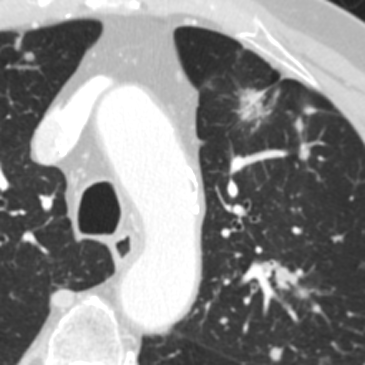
Thoracic CT, series of seven magnified axial images, cranial to caudal, lung window (level -450, width 1500 HU).
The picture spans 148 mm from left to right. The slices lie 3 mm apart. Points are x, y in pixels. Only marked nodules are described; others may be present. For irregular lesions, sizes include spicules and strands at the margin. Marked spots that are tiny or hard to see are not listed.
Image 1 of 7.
This slice shows six pulmonary nodules. (1) 5 mm nodule, close to the pleura, at (30, 56). (2) 14 by 13 mm solid nodule, at (251, 103). (3) 6 mm nodule, away from the chest wall, at (276, 354). (4) Nodule, 7 by 4 mm, at (300, 124). (5) 7 by 5 mm nodule, surrounded by aerated lung, at (304, 155). (6) 5 mm nodule, peripheral, at (309, 112).
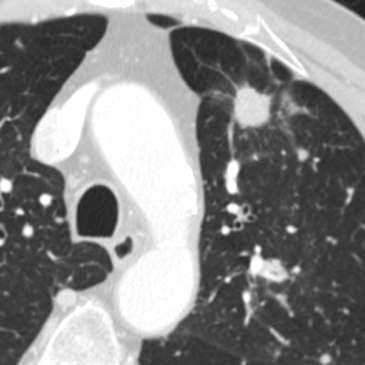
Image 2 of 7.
At least three nodules are seen on this slice. (1) Nodule, 4 mm, surrounded by aerated lung, at (59, 221). (2) Solid nodule, 20 by 19 mm, at (253, 109). (3) 6 mm nodule, away from the chest wall, at (303, 154).
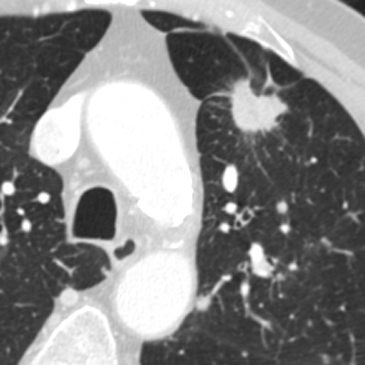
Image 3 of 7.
There are three pulmonary nodules on this slice. (1) Solid nodule, 8 by 6 mm, against the mediastinum or hilum, at (204, 303). (2) Solid nodule, 25 by 22 mm, at (253, 115). (3) 6 by 4 mm nodule, surrounded by aerated lung, at (283, 207).
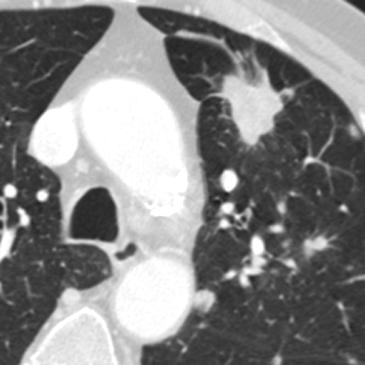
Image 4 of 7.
At least three lesions are seen on this slice. (1) 10 by 8 mm solid nodule, abutting the mediastinal or hilar structures, at (203, 301). (2) Solid mass, 32 by 27 mm, at (254, 109). (3) Nodule, 9 by 4 mm, abutting the pleura, at (353, 128).
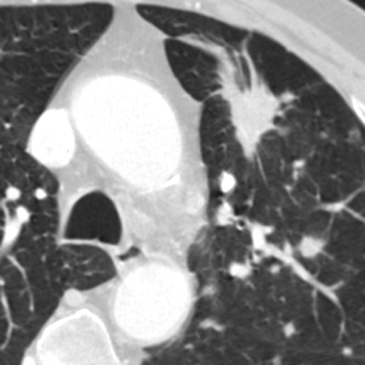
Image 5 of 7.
At least seven lesions are seen on this slice. (1) Nodule, 7 by 5 mm, at (206, 324). (2) Solid nodule, 6 mm, at (210, 292). (3) Group of merging nodules or irregular mass, 42 by 29 mm, at (252, 113). (4) 4 mm nodule, away from the chest wall, at (275, 270). (5) Nodule, 6 by 4 mm, away from the chest wall, at (289, 330). (6) 13 by 10 mm solid nodule, at (310, 247). (7) Nodule, 4 mm, peripheral, at (346, 352).
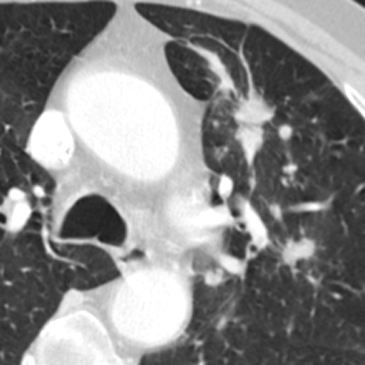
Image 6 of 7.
This slice shows at least six lesions. (1) Solid nodule, 8 mm, at (214, 277). (2) Solid mass, 32 by 18 mm, at (252, 113). (3) Nodule, 7 by 5 mm, surrounded by aerated lung, at (274, 209). (4) 6 mm nodule, away from the chest wall, at (285, 130). (5) 6 by 4 mm nodule, at (290, 169). (6) Solid nodule, 15 by 12 mm, at (294, 252).
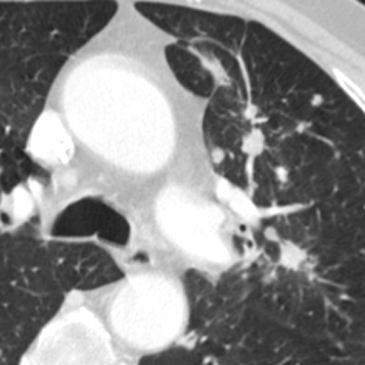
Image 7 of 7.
Six nodules are seen on this slice. (1) Nodule, 7 mm, at (219, 155). (2) 12 by 10 mm solid nodule, at (253, 144). (3) Nodule, 7 by 4 mm, at (284, 175). (4) 13 by 13 mm solid nodule, at (293, 257). (5) Nodule, 5 mm, at (302, 126). (6) Nodule, 6 by 4 mm, at (318, 100).
Impression: Multiple pulmonary lesions.